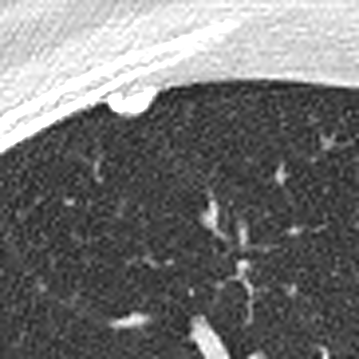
CT of the lungs, enlarged axial slice, lung window (level -550, width 1400 HU).
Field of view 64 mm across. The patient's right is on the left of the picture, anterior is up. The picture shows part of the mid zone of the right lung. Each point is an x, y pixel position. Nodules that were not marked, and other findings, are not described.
Description: A densely calcified lung nodule is seen in the mid zone of the right lung, abutting the pleura; it measures about 10 x 4 mm on this slice. Position: (144, 105).